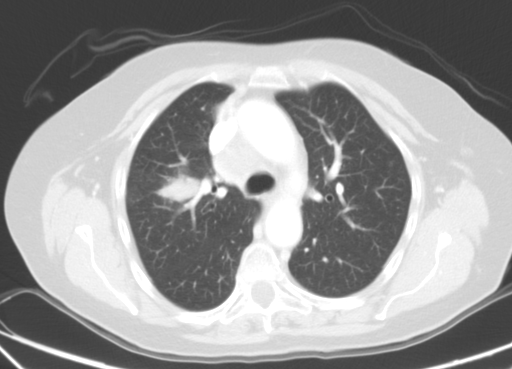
CT of the lungs with intravenous contrast, transverse slice, lung window.
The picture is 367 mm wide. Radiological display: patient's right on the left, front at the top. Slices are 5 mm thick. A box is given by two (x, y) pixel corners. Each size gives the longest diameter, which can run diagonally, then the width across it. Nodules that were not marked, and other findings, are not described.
Description: This slice shows a solid mass of about 29 x 15 mm in the mid zone of the right lung. Its bounding box is (161, 178)-(199, 200).